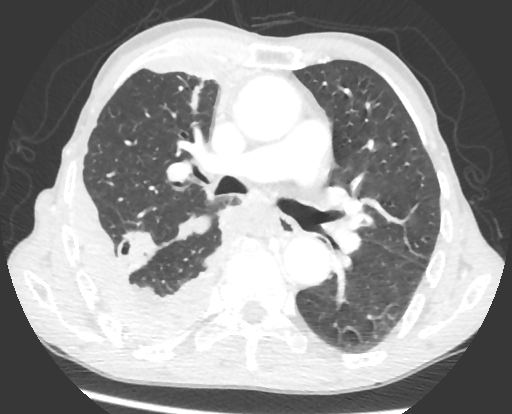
Chest CT with intravenous contrast, series of six axial images, cranial to caudal, lung window.
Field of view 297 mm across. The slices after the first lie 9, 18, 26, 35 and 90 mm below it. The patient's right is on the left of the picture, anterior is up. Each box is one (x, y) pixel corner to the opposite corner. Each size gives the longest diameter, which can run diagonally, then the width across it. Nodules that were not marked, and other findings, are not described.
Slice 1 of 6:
There are two pulmonary nodules on this slice. (1) Solid lesion, 2.8 x 2.2 cm, in the right lower lung, within (118, 230) to (157, 274). (2) 2.4 x 1.3 cm solid lesion in the right lower lung, within (178, 213) to (212, 240).
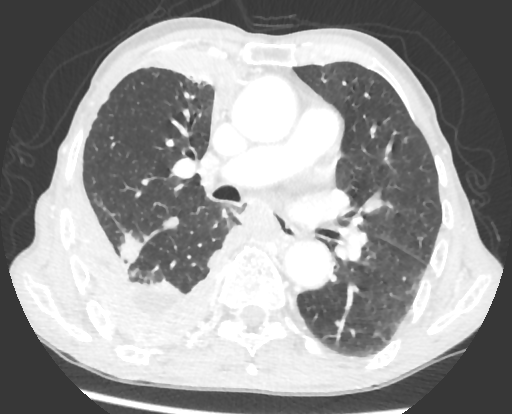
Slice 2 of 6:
A solid lesion is seen in the right lower zone; it measures about 1.8 x 1.7 cm on this slice. Its bounding box is (119, 233) to (145, 263).
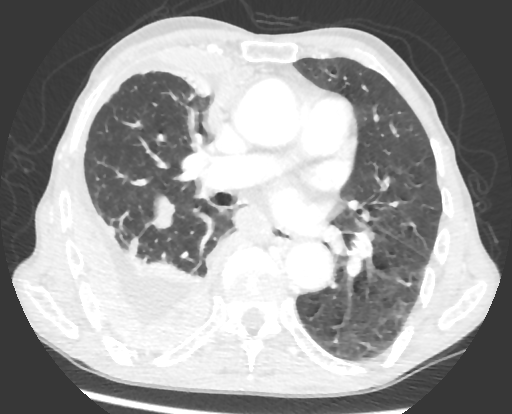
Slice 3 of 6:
There is a solid lesion in the lower zone of the right lung, measuring about 2.1 x 1.4 cm. It lies within (150, 195) to (175, 230).
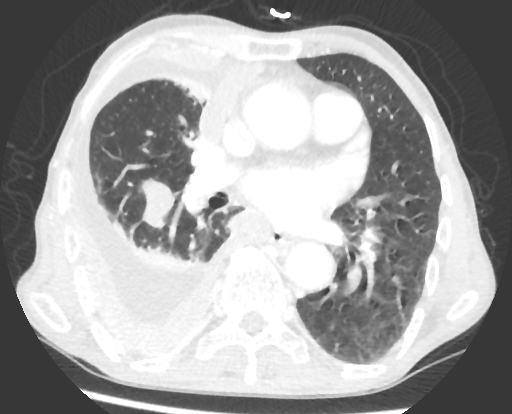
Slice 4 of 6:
There is a solid lesion in the lower zone of the right lung, measuring about 3.0 x 2.2 cm. Position: (141, 180) to (174, 229).
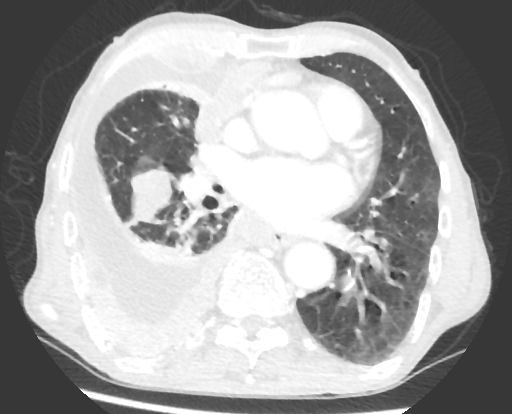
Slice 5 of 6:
There is a solid lesion in the lower zone of the right lung, measuring about 3.9 x 3.0 cm. Its bounding box is (130, 168) to (175, 225).
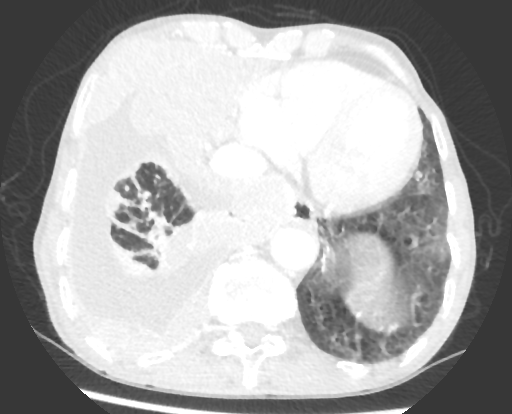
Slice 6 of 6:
No nodule is recorded at this level.
Conclusion: Multiple pulmonary lesions in the right lung.